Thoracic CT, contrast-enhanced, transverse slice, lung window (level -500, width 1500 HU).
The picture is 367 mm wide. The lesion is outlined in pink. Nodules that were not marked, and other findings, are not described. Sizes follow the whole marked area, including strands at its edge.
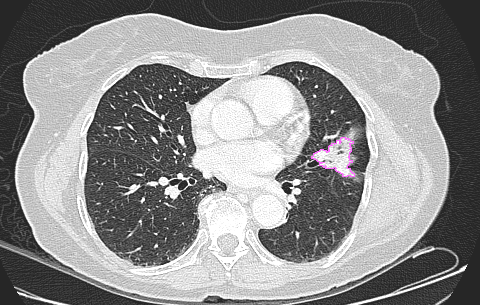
Findings: This slice shows an irregularly shaped solid mass of about 35 x 27 mm in the mid zone of the left lung, subpleural.
IMPRESSION: Solid mass in the mid zone of the left lung, 35 mm.